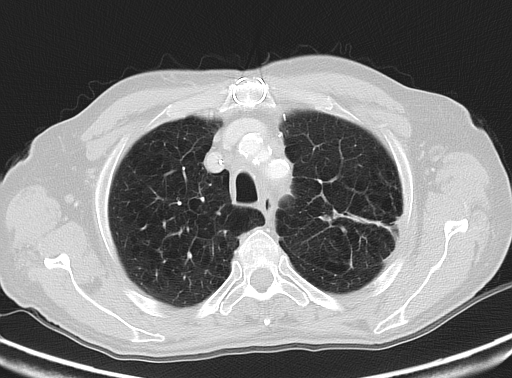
Chest CT with intravenous contrast, series of four axial images, cranial to caudal, lung window (level -450, width 1500 HU).
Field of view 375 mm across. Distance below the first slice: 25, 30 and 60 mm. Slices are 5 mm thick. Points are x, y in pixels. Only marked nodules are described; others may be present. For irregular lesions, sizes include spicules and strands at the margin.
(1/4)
No nodule is recorded at this level.
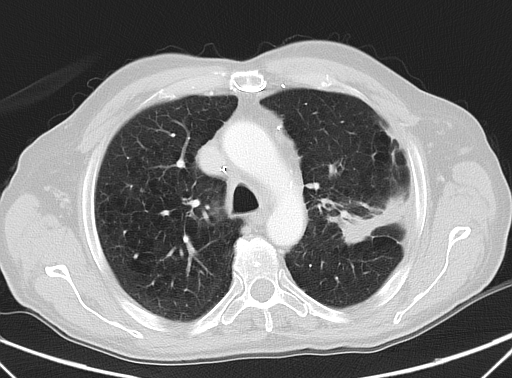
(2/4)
A solid mass is seen in the left upper lobe; it measures about 55 by 20 mm on this slice. It is of uniform soft-tissue density and hides the vessels within it. Location on the image: (353, 233).
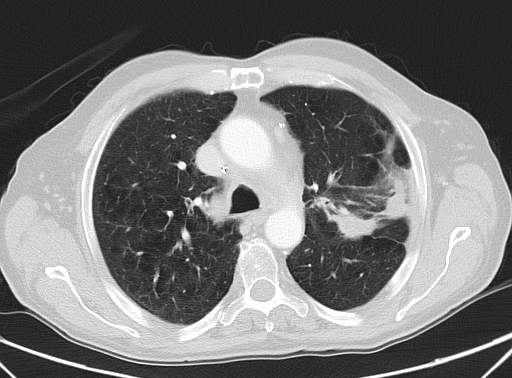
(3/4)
This slice shows an irregular solid mass of about 57 by 27 mm in the left upper lobe. Location on the image: (396, 207).
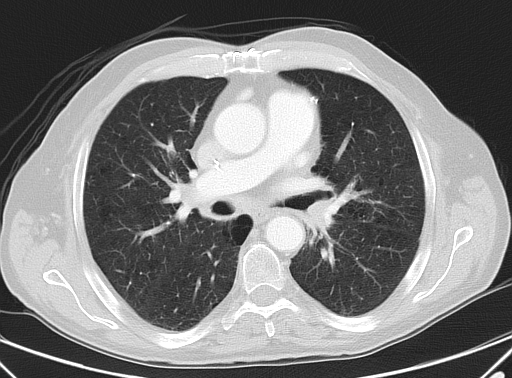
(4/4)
No marked nodule on this slice.
Conclusion: Solid mass in the left upper lobe, up to 57 mm on these images.